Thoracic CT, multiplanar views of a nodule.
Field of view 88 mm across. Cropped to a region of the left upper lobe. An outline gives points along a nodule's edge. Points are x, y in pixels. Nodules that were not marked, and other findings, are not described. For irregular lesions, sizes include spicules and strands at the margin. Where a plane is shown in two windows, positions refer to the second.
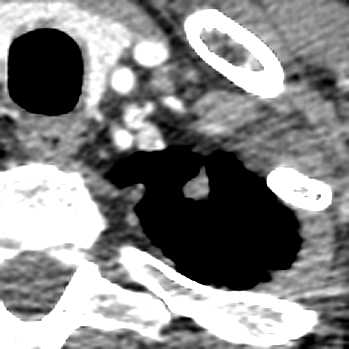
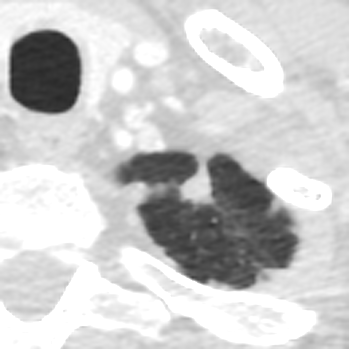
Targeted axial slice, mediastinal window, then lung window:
A solid nodule is seen in the left upper lobe; it measures about 1.1 x 0.9 cm on this slice. It is of uniform soft-tissue density and hides the vessels within it. Its outline runs through 202,167 185,184 183,200 190,206 208,208 214,204 211,176.
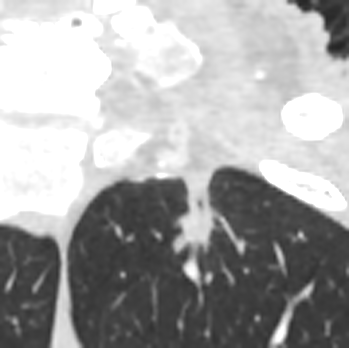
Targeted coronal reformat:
Solid nodule in the left upper lobe, about 1.8 x 1.0 cm. Its edge follows 189,178 191,205 183,218 180,243 204,244 213,223 209,180.
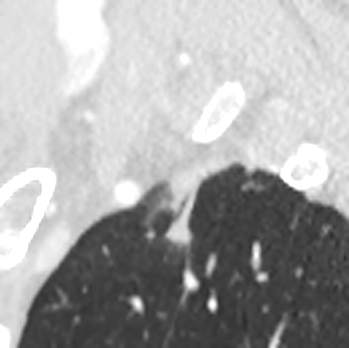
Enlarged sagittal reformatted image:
There is a solid nodule in the left upper lobe, measuring about 1.8 x 0.9 cm. Its edge follows 197,178 171,181 172,197 166,209 175,215 167,236 173,244 183,244 188,238.
Summary: Solid nodule in the left upper lobe. It has a volume of about 570 mm³ and a craniocaudal extent of 17 mm.